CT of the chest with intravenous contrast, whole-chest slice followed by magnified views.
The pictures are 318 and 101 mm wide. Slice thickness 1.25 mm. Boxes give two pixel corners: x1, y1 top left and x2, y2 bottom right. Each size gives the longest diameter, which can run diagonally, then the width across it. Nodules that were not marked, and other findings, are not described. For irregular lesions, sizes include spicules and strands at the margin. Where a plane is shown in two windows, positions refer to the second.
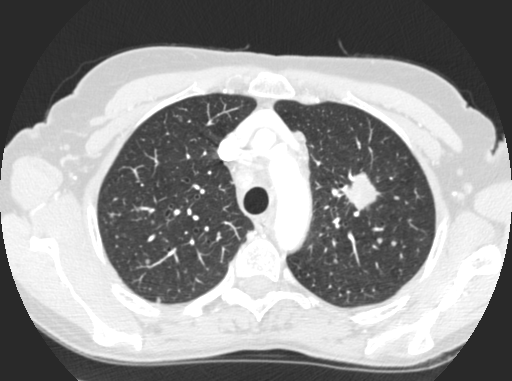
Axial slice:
Irregular nodule or cluster of touching nodules in the upper zone of the left lung, away from the chest wall, about 24 by 21 mm. Its bounding box is x1=341 y1=173 x2=377 y2=209.
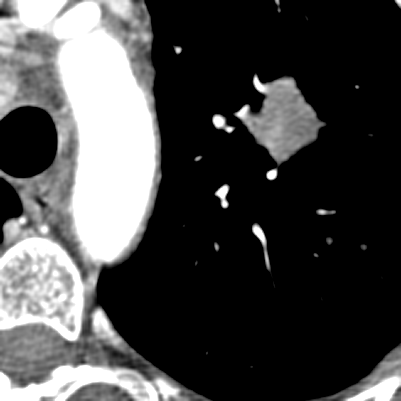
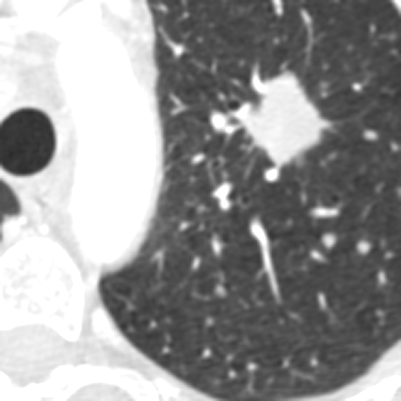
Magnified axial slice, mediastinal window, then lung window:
Irregular nodule or cluster of touching nodules in the upper zone of the left lung, surrounded by aerated lung, about 24 by 21 mm. It is of soft-tissue attenuation, about 50 HU. Position: x1=235 y1=75 x2=323 y2=163.
Impression: Solid pulmonary nodule in the upper zone of the left lung, up to 24 mm on these images.